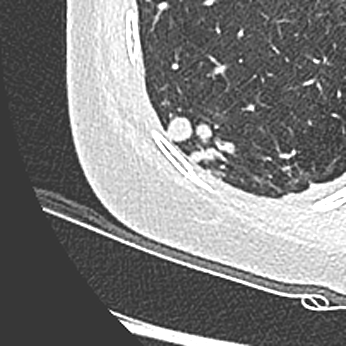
Chest CT, targeted transverse slice, lung window settings.
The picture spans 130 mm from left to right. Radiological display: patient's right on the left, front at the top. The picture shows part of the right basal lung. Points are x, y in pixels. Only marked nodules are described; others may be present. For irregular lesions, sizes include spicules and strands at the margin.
Findings: At least three nodules are seen on this slice. (1) 10 by 10 mm solid lung nodule in the right basal zone, against the costal pleura, at (181, 129). (2) Solid lung nodule, 9 by 6 mm, in the right basal zone, in contact with the chest wall pleura, at (204, 131). (3) 16 by 7 mm cluster of touching nodules or irregular nodule in the basal zone of the right lung, abutting the pleura, at (209, 156).
IMPRESSION: Multiple pulmonary nodules, up to 16 mm here.